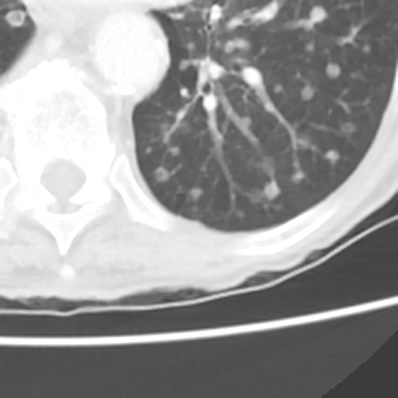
Chest CT, series of five enlarged axial images, cranial to caudal, lung window.
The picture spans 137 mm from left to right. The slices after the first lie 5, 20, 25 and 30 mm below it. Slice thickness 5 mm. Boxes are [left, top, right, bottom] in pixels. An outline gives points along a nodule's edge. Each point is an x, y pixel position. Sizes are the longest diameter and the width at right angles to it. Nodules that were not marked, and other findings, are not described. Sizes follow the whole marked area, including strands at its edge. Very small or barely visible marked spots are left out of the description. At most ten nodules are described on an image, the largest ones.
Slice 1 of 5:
Numerous pulmonary nodules are seen on this slice. (1) Nodule, 6 mm, within [8, 13, 25, 27]. (2) 6 mm nodule, within [154, 169, 168, 183]. (3) 5 mm nodule, within [178, 60, 190, 75]. (4) Nodule, 6 x 3 mm, close to the pleura, within [188, 190, 203, 198]. (5) Nodule, 6 mm, close to the pleura, within [267, 182, 282, 198]. (6) Nodule, 6 mm, surrounded by aerated lung, within [299, 86, 314, 100]. (7) Irregular nodule or cluster of touching nodules, 12 x 5 mm, surrounded by aerated lung, outline 320,4 314,9 313,16 304,29 306,34 314,31 314,26 326,16. (8) 7 x 4 mm nodule, surrounded by aerated lung, within [325, 64, 342, 75]. (9) Nodule, 4 mm, close to the pleura, within [329, 150, 339, 162]. (10) Nodule, 5 mm, close to the pleura, within [342, 122, 352, 134].
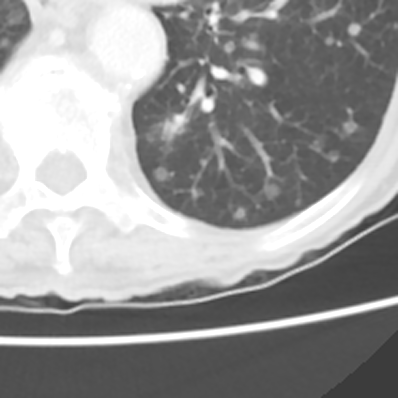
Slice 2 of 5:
At least 11 nodules are seen on this slice. (1) Nodule, 7 mm, within [154, 165, 173, 181]. (2) 13 x 7 mm nodule, within [160, 115, 190, 142]. (3) Nodule, 4 mm, away from the chest wall, within [225, 41, 236, 52]. (4) Nodule, 6 x 4 mm, within [232, 209, 247, 222]. (5) Nodule, 6 mm, peripheral, within [265, 184, 279, 200]. (6) Nodule, 3 mm, peripheral, within [295, 197, 301, 203]. (7) Nodule, 3 mm, surrounded by aerated lung, within [325, 36, 333, 42]. (8) 5 mm nodule, peripheral, within [330, 150, 339, 162]. (9) 5 mm nodule, subpleural, within [345, 124, 356, 135]. (10) 5 mm nodule, within [349, 23, 362, 35].
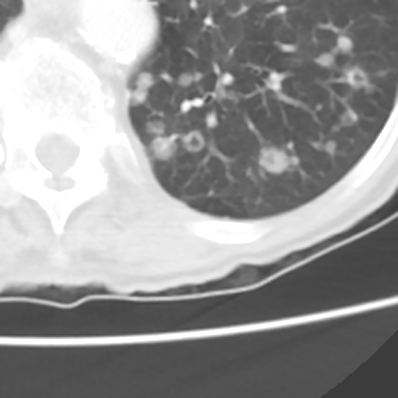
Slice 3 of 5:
11 nodules are seen on this slice. (1) Nodule, 14 x 6 mm, within [132, 73, 156, 107]. (2) 8 x 6 mm nodule, within [147, 120, 168, 134]. (3) 11 x 9 mm nodule, within [150, 137, 180, 162]. (4) Solid nodule, 10 x 5 mm, within [176, 72, 202, 85]. (5) Nodule, 8 mm, within [184, 130, 204, 149]. (6) 16 x 11 mm nodule, within [254, 146, 299, 175]. (7) 6 mm nodule, away from the chest wall, within [319, 51, 335, 70]. (8) 6 mm nodule, away from the chest wall, within [337, 36, 352, 53]. (9) Nodule, 11 x 6 mm, peripheral, within [330, 108, 354, 132]. (10) Nodule, 9 x 7 mm, within [346, 64, 367, 89].
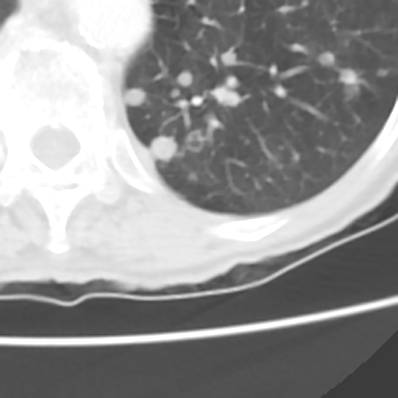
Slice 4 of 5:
This slice shows at least nine nodules. (1) Nodule, 7 mm, within [126, 90, 145, 104]. (2) 10 x 8 mm nodule, within [147, 135, 175, 160]. (3) Irregular nodule or cluster of touching nodules, 11 x 6 mm, within [171, 69, 192, 98]. (4) 8 mm nodule, within [184, 130, 207, 151]. (5) 12 x 10 mm solid nodule, within [212, 76, 239, 106]. (6) 6 mm nodule, away from the chest wall, within [222, 51, 236, 66]. (7) 7 x 5 mm nodule, away from the chest wall, within [318, 53, 335, 67]. (8) Nodule, 7 mm, within [338, 69, 358, 85]. (9) Nodule, 4 mm, subpleural, within [378, 69, 389, 80].
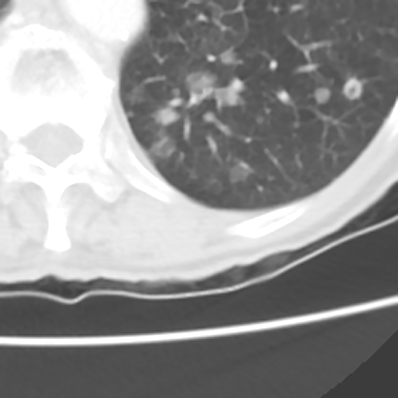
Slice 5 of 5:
At least seven nodules are seen on this slice. (1) Nodule, 8 mm, within [154, 133, 175, 157]. (2) 10 x 8 mm solid nodule, within [154, 103, 179, 128]. (3) Nodule, 4 mm, away from the chest wall, within [205, 111, 215, 121]. (4) Cluster of touching nodules or irregular nodule, 20 x 12 mm, within [188, 71, 243, 110]. (5) 6 mm nodule, surrounded by aerated lung, within [222, 47, 239, 64]. (6) Nodule, 6 mm, away from the chest wall, within [315, 90, 331, 104]. (7) 8 x 6 mm nodule, within [344, 77, 361, 98].
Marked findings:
Multiple pulmonary nodules.